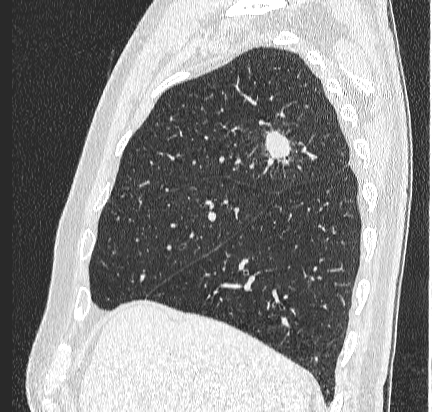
CT of the chest, sagittal reconstruction, lung window settings.
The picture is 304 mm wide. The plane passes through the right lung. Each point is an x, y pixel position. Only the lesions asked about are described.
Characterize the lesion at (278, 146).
Solid mass in the right upper lobe, about 27 x 20 mm.